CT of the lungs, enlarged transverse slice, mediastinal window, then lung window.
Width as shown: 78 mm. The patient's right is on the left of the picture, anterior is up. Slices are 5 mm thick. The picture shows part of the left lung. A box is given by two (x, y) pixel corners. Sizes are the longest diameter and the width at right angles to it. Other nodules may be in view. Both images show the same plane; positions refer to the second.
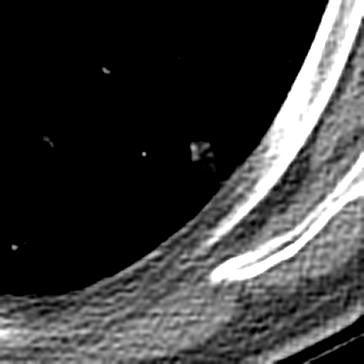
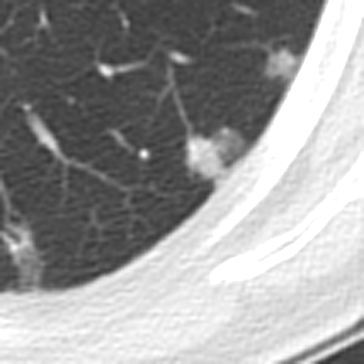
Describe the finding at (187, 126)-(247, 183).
Nodule in the left lung, about 14 by 10 mm.
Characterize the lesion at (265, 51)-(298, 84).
Nodule in the left lung, about 8 by 6 mm.